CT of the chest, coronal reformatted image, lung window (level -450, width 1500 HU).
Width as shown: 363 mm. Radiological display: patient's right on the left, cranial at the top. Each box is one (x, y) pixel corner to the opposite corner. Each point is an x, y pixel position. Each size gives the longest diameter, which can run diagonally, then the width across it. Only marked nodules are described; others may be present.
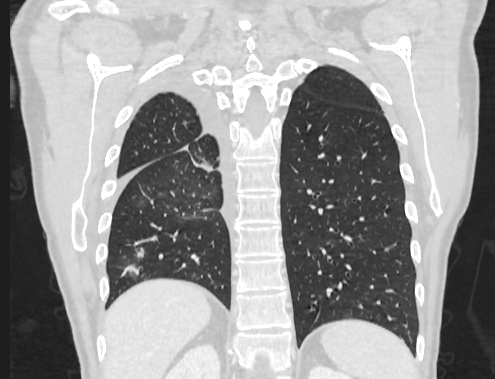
This plane shows two pulmonary nodules. (1) 0.7 x 0.7 cm solid nodule in the right lower lobe, within (128, 266) to (137, 276). (2) Solid nodule, 0.4 x 0.3 cm, in the right lower lobe, at (140, 253).